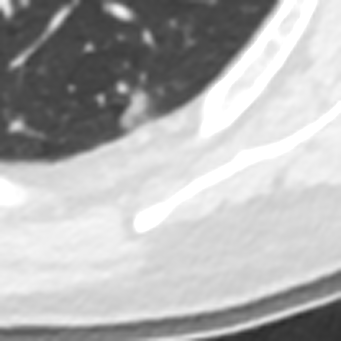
CT of the chest, five enlarged axial slices from top to bottom, lung window settings.
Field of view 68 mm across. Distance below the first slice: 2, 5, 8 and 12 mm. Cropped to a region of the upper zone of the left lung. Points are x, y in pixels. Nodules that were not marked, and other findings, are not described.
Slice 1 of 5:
A solid nodule is seen in the upper zone of the left lung; it measures about 0.9 x 0.6 cm on this slice. It is larger on the slices below. Position: (141, 107).
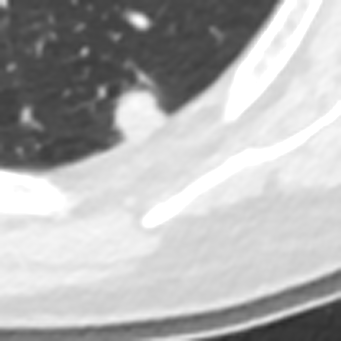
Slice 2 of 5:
There is a solid nodule in the left upper zone, measuring about 1.1 x 0.9 cm. It is larger on the slices below.
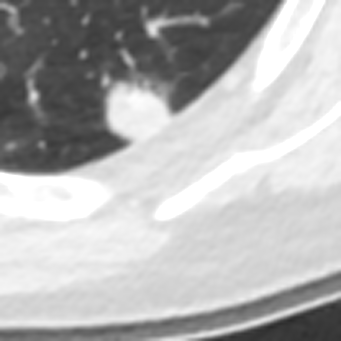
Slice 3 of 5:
There is a solid nodule in the upper zone of the left lung, measuring about 1.3 x 1.2 cm.
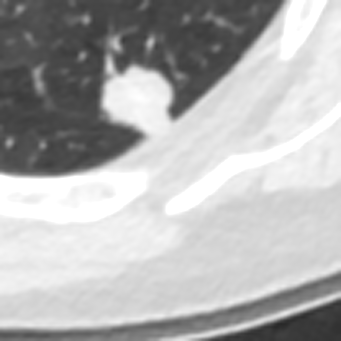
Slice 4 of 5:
Solid nodule in the upper zone of the left lung, in contact with the chest wall pleura, about 1.6 x 1.3 cm. It is of uniform soft-tissue density and hides the vessels within it.
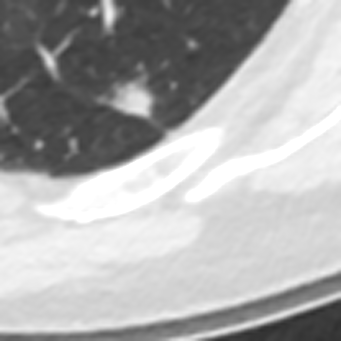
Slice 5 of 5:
There is a solid nodule in the upper zone of the left lung, measuring about 0.6 x 0.5 cm. It is larger on the slices above. Position: (139, 103).
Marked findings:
Solid nodule in the upper zone of the left lung. It measures 1.6 x 1.3 cm on its widest slice and 14 mm from top to bottom, volume about 1.2 mL.